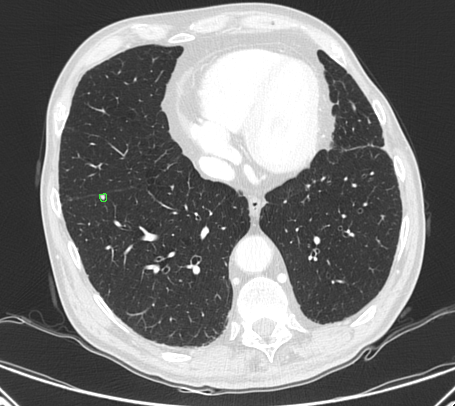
CT of the chest with intravenous contrast, axial slice, lung window (level -550, width 1400 HU).
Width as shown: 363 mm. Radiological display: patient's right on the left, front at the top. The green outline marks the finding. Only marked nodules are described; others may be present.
Findings: A nodule is seen in the lower zone of the right lung, away from the chest wall; it measures about 5 mm on this slice.
IMPRESSION: Nodule in the lower zone of the right lung, 5 mm in average diameter.